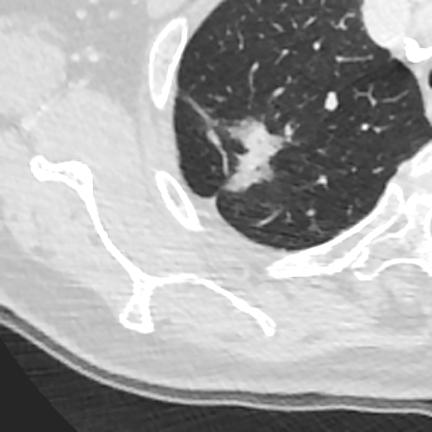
Thoracic CT, axial image, magnified, lung window settings.
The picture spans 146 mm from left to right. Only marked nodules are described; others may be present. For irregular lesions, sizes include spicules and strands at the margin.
This slice shows a solid mass of about 28 by 23 mm in the lung. It is larger on the slices below.